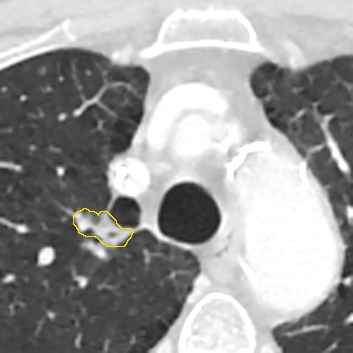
Chest CT, enlarged axial image, lung window settings.
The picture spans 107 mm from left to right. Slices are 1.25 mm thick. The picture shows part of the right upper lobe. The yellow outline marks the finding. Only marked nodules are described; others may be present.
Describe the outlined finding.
A solid lung nodule is seen in the right upper lobe; it measures about 18 by 9 mm on this slice.